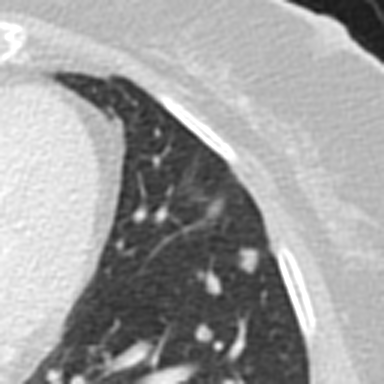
CT of the chest, series of six enlarged axial images, cranial to caudal, lung window.
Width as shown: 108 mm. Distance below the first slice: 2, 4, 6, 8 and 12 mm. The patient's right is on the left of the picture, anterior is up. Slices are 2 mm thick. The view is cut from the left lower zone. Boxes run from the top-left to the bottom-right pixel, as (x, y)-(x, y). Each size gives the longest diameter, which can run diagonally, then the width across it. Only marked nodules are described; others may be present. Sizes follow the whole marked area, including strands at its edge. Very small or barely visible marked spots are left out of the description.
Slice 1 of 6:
This slice shows three pulmonary nodules. (1) Pulmonary nodule, 6 mm, in the left lung, away from the chest wall, within (195, 324)-(215, 344). (2) Pulmonary nodule, 9 by 6 mm, in the lower zone of the left lung, peripheral, within (198, 270)-(223, 299). (3) Pulmonary nodule, 8 mm, in the left lower lung, peripheral, within (240, 249)-(260, 275).
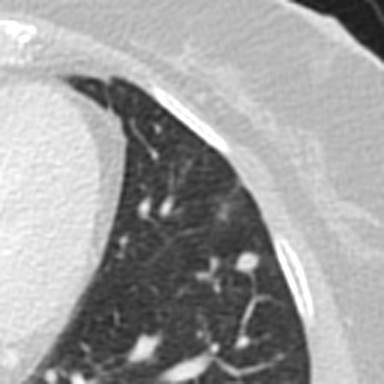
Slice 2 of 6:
This slice shows at least two nodules. (1) Irregular nodule or cluster of touching nodules, 8 by 4 mm, in the left lower zone, within (198, 258)-(221, 281). (2) Pulmonary nodule, 8 mm, in the lower zone of the left lung, within (235, 252)-(260, 272).
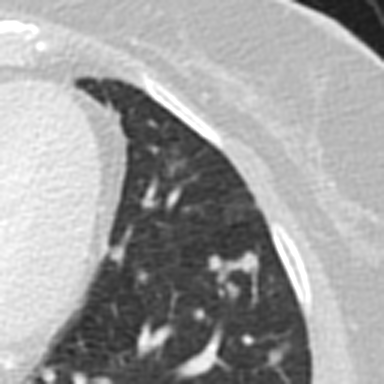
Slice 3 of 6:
This slice shows at least five nodules. (1) 6 by 4 mm pulmonary nodule in the left lung, within (109, 246)-(125, 263). (2) 4 mm pulmonary nodule in the left lung, within (138, 273)-(149, 284). (3) 4 mm pulmonary nodule in the left lung, within (195, 309)-(206, 323). (4) Cluster of touching nodules or irregular nodule, 15 by 14 mm, in the left lower lung, peripheral, within (210, 252)-(263, 299). (5) 5 mm pulmonary nodule in the left lung, within (267, 348)-(284, 365).
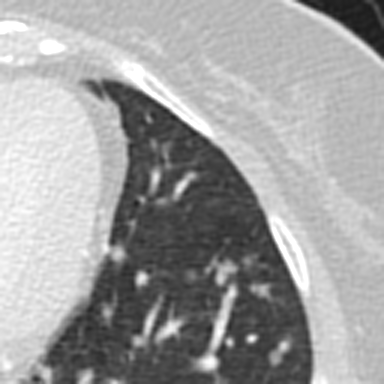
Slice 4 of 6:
This slice shows at least eight nodules. (1) Irregular nodule or cluster of touching nodules, 12 by 5 mm, in the left lung, within (97, 289)-(119, 326). (2) 6 mm pulmonary nodule in the left lung, within (109, 243)-(128, 263). (3) Pulmonary nodule, 6 by 4 mm, in the left lung, surrounded by aerated lung, within (135, 270)-(149, 290). (4) Pulmonary nodule, 5 mm, in the left lower lung, within (183, 270)-(197, 287). (5) Pulmonary nodule, 8 by 6 mm, in the lower zone of the left lung, within (216, 261)-(239, 287). (6) Pulmonary nodule, 4 mm, in the left lung, within (225, 337)-(236, 350). (7) Cluster of touching nodules or irregular nodule, 9 by 5 mm, in the left lung, subpleural, within (249, 283)-(275, 304). (8) Pulmonary nodule, 8 by 5 mm, in the left lung, close to the pleura, within (267, 342)-(292, 368).
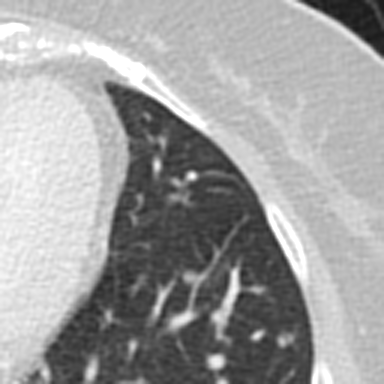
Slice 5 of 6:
This slice shows at least two nodules. (1) Pulmonary nodule, 5 mm, in the left lower zone, within (183, 271)-(197, 286). (2) 6 mm pulmonary nodule in the left lung, within (276, 331)-(293, 349).
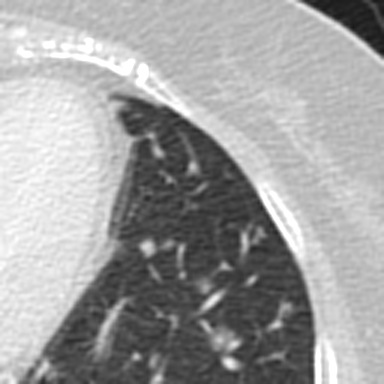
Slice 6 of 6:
This slice shows at least six nodules. (1) Pulmonary nodule, 6 mm, in the left lung, within (141, 238)-(158, 259). (2) Pulmonary nodule, 5 by 3 mm, in the left lung, surrounded by aerated lung, within (150, 354)-(161, 370). (3) 6 mm pulmonary nodule in the lower zone of the left lung, within (195, 276)-(215, 296). (4) 8 by 6 mm pulmonary nodule in the left lung, surrounded by aerated lung, within (210, 327)-(235, 353). (5) Irregular nodule or cluster of touching nodules, 5 by 3 mm, in the left lung, close to the pleura, within (252, 228)-(266, 245). (6) 6 by 4 mm pulmonary nodule in the left lung, within (279, 303)-(293, 320).
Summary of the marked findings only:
These slices show multiple nodules in the left lung.